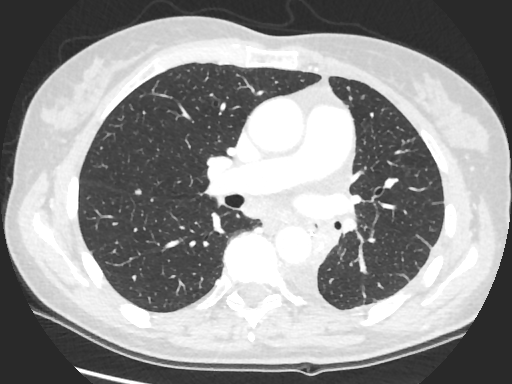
CT of the lungs, axial image, lung window (level -550, width 1400 HU).
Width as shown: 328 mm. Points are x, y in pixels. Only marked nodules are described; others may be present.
{"findings": "Two nodules are seen on this slice. (1) Nodule, 5 mm, in the right mid zone, away from the chest wall, at (138, 192). (2) 3 mm nodule in the mid zone of the right lung, surrounded by aerated lung, at (152, 200).", "impression": "Two pulmonary nodules in the right lung, the largest 5 mm on this slice."}